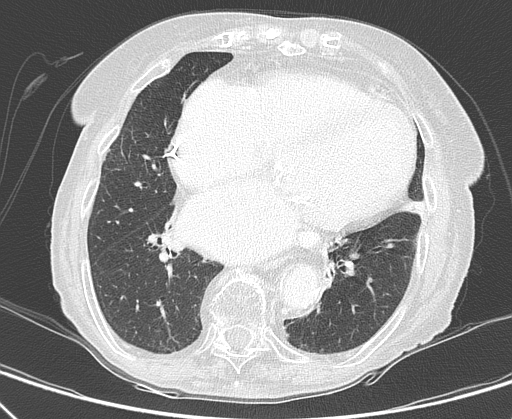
Thoracic CT, contrast-enhanced, four axial slices from top to bottom, lung window.
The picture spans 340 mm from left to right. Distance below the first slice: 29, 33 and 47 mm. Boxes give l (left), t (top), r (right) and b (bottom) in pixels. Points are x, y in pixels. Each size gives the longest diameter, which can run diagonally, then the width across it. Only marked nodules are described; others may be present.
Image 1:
Nodule in the left lower zone, surrounded by aerated lung, about 4 mm. It lies at (370, 279).
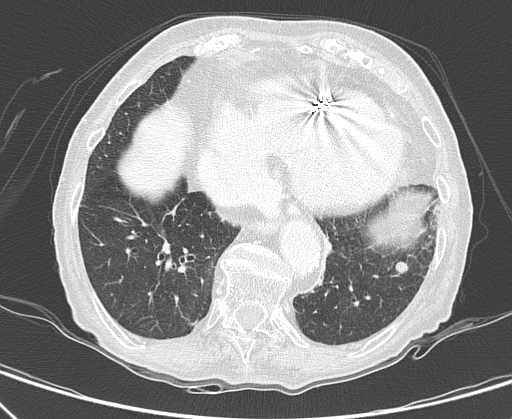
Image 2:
This slice shows a solid nodule of about 10 by 8 mm in the left lower zone. It is of uniform soft-tissue density and hides the vessels within it. It lies within l=395, t=263, r=409, b=274.
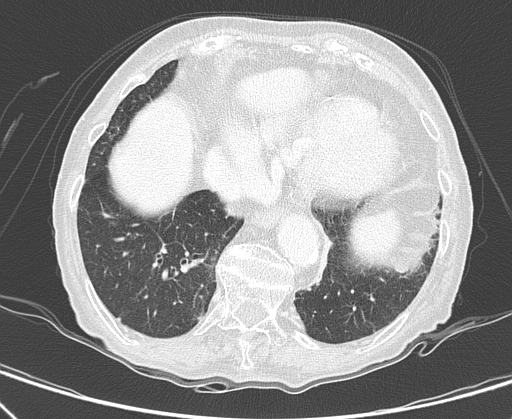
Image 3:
A solid nodule is seen in the left lower lung; it measures about 8 mm on this slice. Its bounding box is l=396, t=263, r=408, b=272.
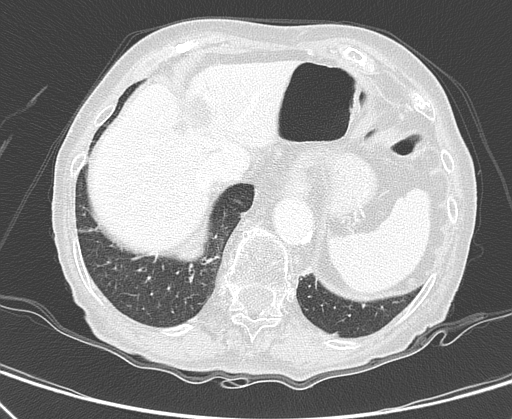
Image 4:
This slice shows a nodule of about 4 mm in the left lower zone, against the costal pleura. Its bounding box is l=333, t=332, r=339, b=336.
IMPRESSION: Multiple pulmonary nodules in the left lung.